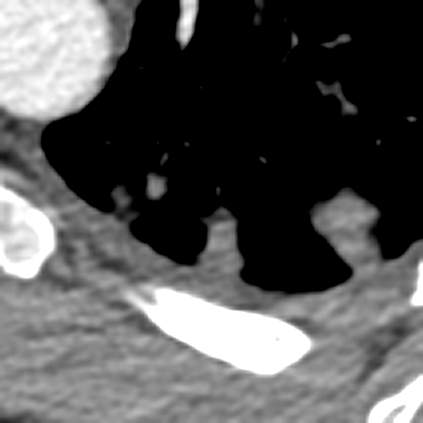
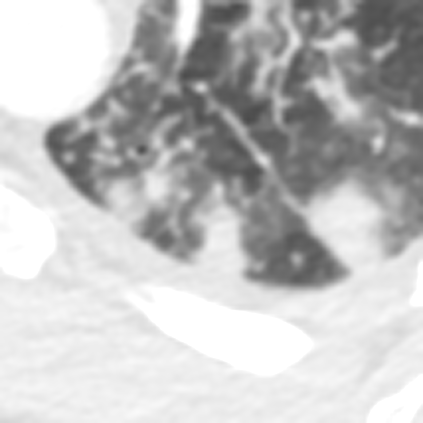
Chest CT, axial slice, magnified, shown in a soft-tissue window and a lung window.
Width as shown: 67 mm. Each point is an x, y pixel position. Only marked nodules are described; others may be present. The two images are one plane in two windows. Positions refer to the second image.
- Findings: There are three pulmonary nodules on this slice. (1) 11 x 8 mm lesion, at (133, 206). (2) 12 x 10 mm lesion, at (223, 236). (3) 15 x 14 mm lesion, at (353, 224).
- Impression: Multiple pulmonary nodules, up to 15 mm here.